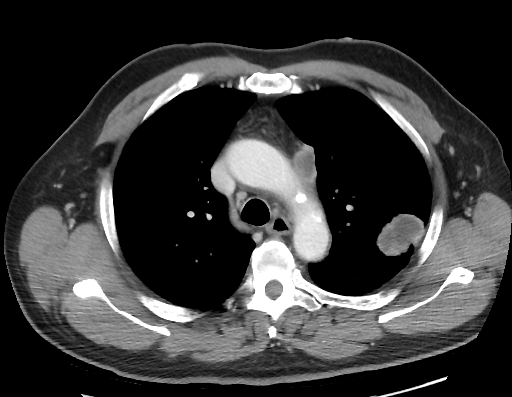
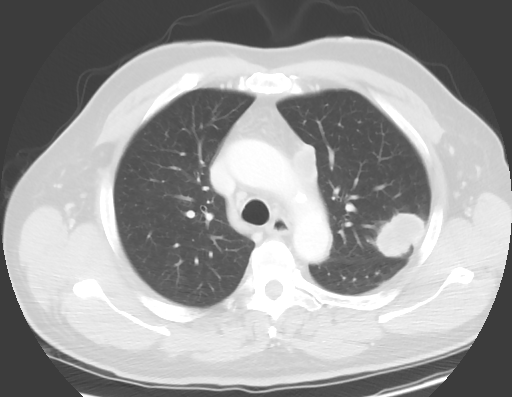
CT of the chest with intravenous contrast, transverse slice, mediastinal window, then lung window.
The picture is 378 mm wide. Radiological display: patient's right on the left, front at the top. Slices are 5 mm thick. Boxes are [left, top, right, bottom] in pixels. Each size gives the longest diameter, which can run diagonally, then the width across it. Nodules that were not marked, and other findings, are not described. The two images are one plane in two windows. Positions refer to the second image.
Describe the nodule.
There is a solid mass in the left lung, in contact with the chest wall pleura, measuring about 39 by 29 mm.
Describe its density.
It is of uniform soft-tissue density and hides the vessels within it. On the soft-tissue window it remains visible, about 10 HU.
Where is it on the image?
Its bounding box is [377, 213, 425, 259].